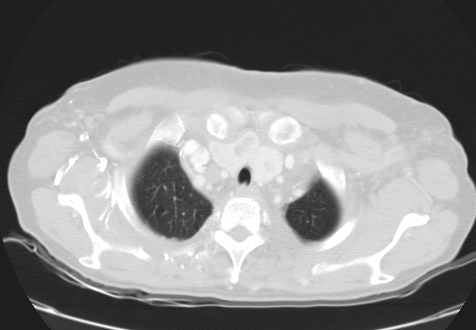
Thoracic CT, seven axial slices from top to bottom, lung window (level -450, width 1500 HU).
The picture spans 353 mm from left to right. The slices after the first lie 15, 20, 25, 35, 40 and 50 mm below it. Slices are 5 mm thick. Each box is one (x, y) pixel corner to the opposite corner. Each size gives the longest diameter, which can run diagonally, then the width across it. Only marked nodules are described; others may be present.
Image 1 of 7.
No nodule is recorded at this level.
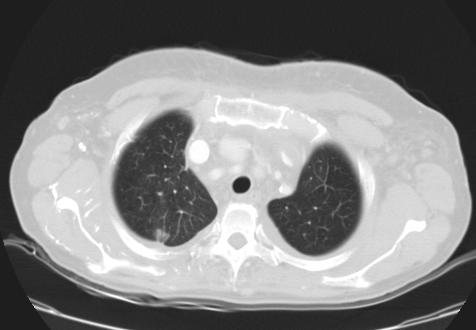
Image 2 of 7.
This slice shows a solid mass of about 14 by 10 mm in the right lung, posteriorly. Location on the image: (153, 229) to (171, 243).
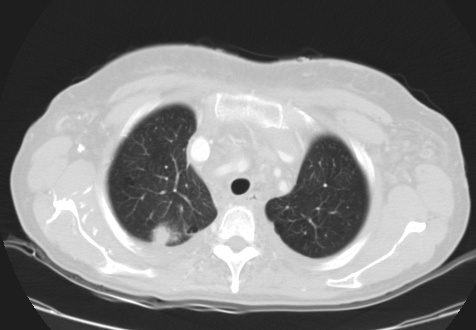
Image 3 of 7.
A solid mass is seen in the right lung, posteriorly; it measures about 24 by 17 mm on this slice. Its bounding box is (148, 223) to (180, 245).
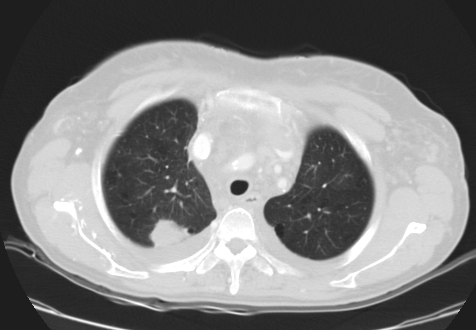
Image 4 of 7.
This slice shows a solid mass of about 31 by 21 mm in the right lung, posteriorly. It is dense throughout, with no ground-glass part. Its bounding box is (150, 219) to (191, 247).
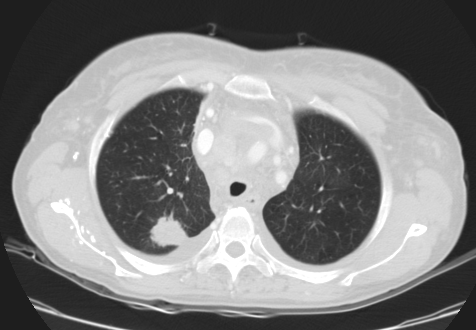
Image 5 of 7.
This slice shows a solid mass of about 29 by 24 mm in the right lung, posteriorly. It lies within (150, 216) to (188, 246).
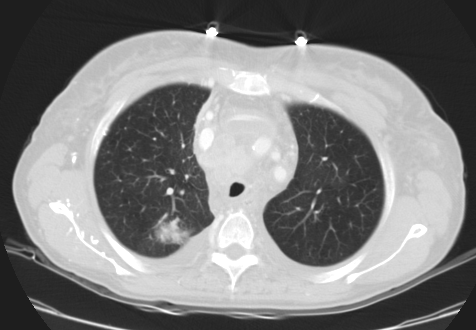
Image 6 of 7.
This slice shows a solid mass of about 31 by 21 mm in the right lung, posteriorly. Its bounding box is (153, 217) to (194, 245).
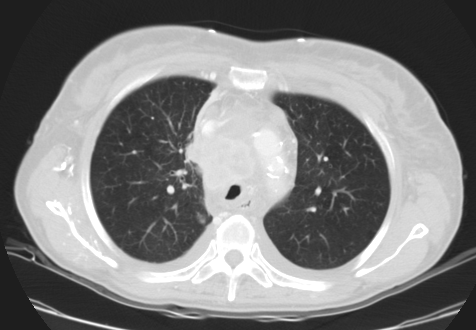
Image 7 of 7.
Nodule in the right lung, posteriorly, about 8 by 6 mm. Location on the image: (198, 215) to (206, 224).
Impression: Two lesions are seen on these slices in the right lung.